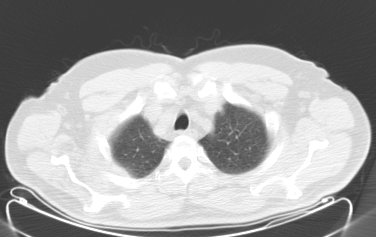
Chest CT, series of three axial images, cranial to caudal, lung window settings.
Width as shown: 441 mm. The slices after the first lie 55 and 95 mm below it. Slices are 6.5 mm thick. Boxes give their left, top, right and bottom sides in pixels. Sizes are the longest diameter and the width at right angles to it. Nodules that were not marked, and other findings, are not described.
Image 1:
No nodule is marked on this slice.
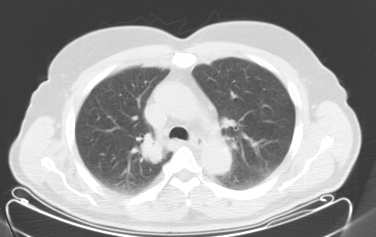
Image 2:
A solid lung mass is seen in the right upper lobe, against the mediastinum or hilum; it measures about 40 x 32 mm on this slice. Location on the image: left=140, top=132, right=167, bottom=164.
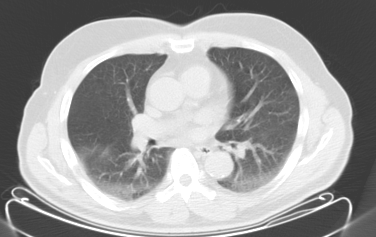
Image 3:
No marked nodule on this slice.
Conclusion: Solid lung mass in the right upper lobe, up to 40 mm on these images.